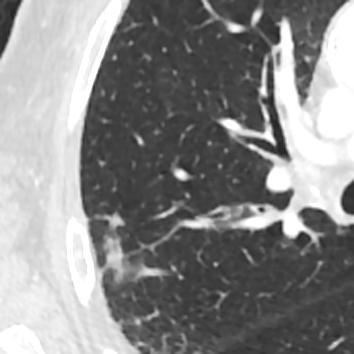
Thoracic CT, series of four magnified axial images, cranial to caudal, lung window (level -550, width 1400 HU).
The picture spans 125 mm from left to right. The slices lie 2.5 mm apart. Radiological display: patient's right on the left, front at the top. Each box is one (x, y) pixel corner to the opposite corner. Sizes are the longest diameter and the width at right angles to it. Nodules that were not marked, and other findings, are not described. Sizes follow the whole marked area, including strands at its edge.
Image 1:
There is a solid nodule in the lung, measuring about 17 x 7 mm. Position: (107, 238) to (124, 284).
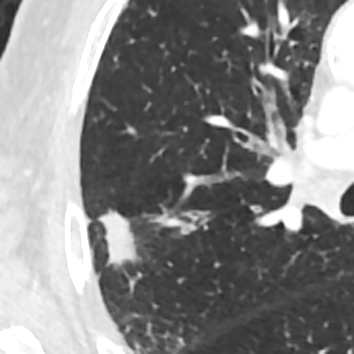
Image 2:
About 20 x 16 mm here. It is of uniform soft-tissue density and hides the vessels within it. Position: (99, 212) to (139, 264).
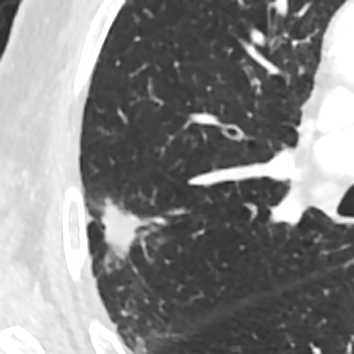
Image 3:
At this level it is about 23 x 16 mm. Its bounding box is (103, 200) to (147, 262).
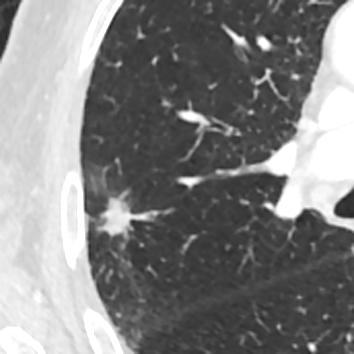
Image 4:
The nodule measures about 14 x 12 mm here. It lies within (101, 198) to (133, 236).
Conclusion: Solid nodule in the lung, up to 23 mm on these images.